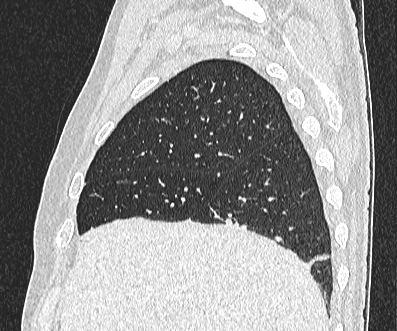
CT of the lungs, sagittal reformat, lung window (level -500, width 1500 HU).
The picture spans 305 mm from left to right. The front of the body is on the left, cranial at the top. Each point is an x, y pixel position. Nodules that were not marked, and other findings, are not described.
Description: This plane shows a nodule of about 0.4 x 0.4 cm in the lung. It lies at (218, 173).
Summary: Nodule in the lung, 0.4 cm in average diameter.